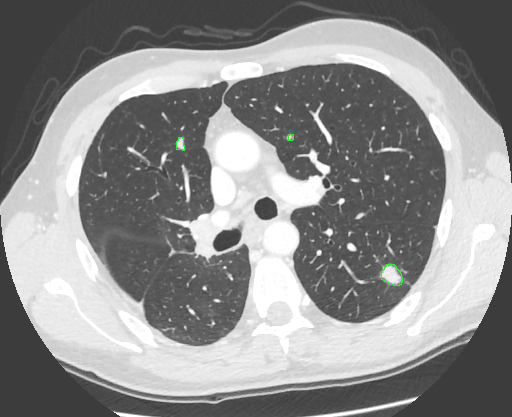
Thoracic CT, contrast-enhanced, axial slice, lung window.
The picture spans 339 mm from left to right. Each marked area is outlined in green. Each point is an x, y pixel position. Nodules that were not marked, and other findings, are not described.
- Findings: There are three pulmonary nodules on this slice. (1) Pulmonary nodule, 8 by 6 mm, in the mid zone of the right lung, anterior, at (180, 143). (2) 4 mm pulmonary nodule in the left mid zone, anteriorly, surrounded by aerated lung, at (291, 136). (3) Solid pulmonary nodule, 15 by 12 mm, in the left lung, posteriorly, peripheral, at (391, 274).